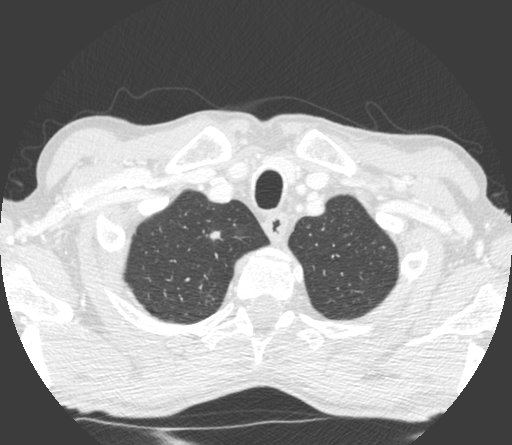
CT of the lungs with intravenous contrast, transverse slice, lung window (level -600, width 1600 HU).
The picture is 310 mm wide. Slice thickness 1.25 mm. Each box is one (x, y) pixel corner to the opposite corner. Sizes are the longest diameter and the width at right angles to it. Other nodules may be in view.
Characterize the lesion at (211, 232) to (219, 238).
Solid nodule in the right upper lobe, about 6 by 4 mm.